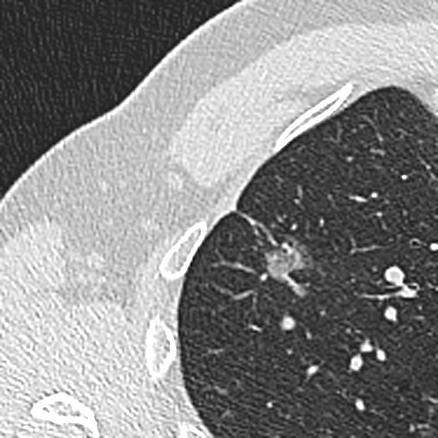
CT of the lungs, series of six magnified axial images, cranial to caudal, lung window.
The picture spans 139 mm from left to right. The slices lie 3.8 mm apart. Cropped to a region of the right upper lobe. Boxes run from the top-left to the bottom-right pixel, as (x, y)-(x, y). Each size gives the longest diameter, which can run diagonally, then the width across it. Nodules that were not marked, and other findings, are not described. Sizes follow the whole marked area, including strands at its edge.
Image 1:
There is a solid nodule in the right upper lobe, measuring about 10 by 9 mm. It is larger on the slices below. Its bounding box is (267, 251)-(294, 280).
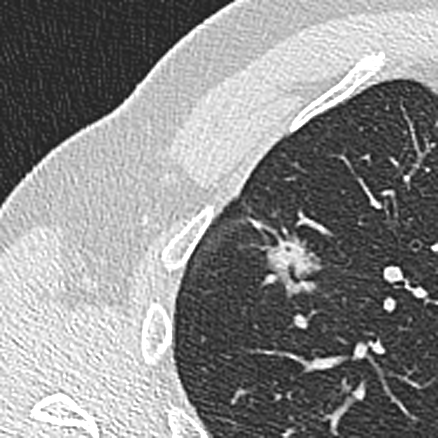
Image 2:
A solid nodule is seen in the right upper lobe; it measures about 19 by 15 mm on this slice. It is larger on the slices below. Position: (269, 246)-(320, 299).
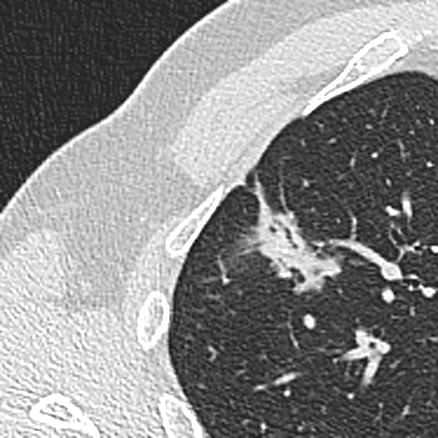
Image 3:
An irregular solid nodule is seen in the right upper lobe; it measures about 29 by 18 mm on this slice. Location on the image: (260, 212)-(341, 292).
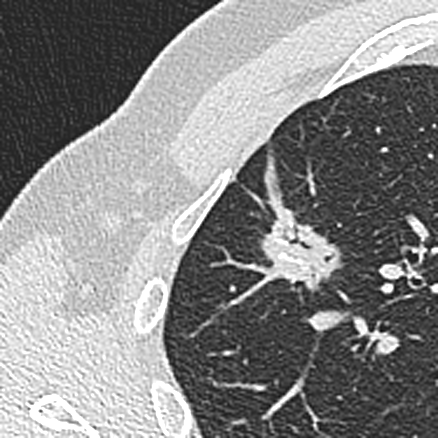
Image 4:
Solid nodule in the right upper lobe, about 28 by 20 mm. It lies within (262, 208)-(339, 289).
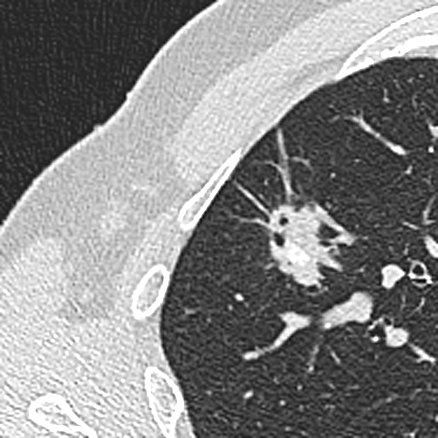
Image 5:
This slice shows a solid nodule of about 27 by 19 mm in the right upper lobe. It lies within (272, 206)-(329, 287).
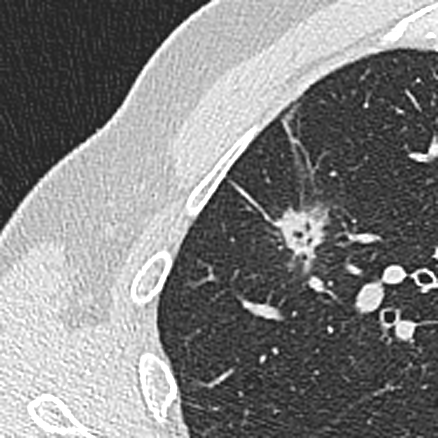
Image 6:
Solid nodule in the right upper lobe, about 18 by 15 mm. It is larger on the slices above. It lies within (274, 208)-(327, 259).
Impression: Solid nodule in the right upper lobe. It has a volume of about 5.6 mL and a craniocaudal extent of 24 mm.